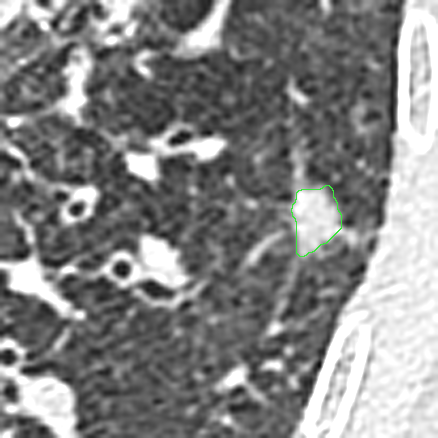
CT of the lungs, axial image, magnified, lung window (level -550, width 1400 HU).
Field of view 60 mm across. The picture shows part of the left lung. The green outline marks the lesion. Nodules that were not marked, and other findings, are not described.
FINDINGS: Solid lung nodule in the left lung, about 10 by 7 mm.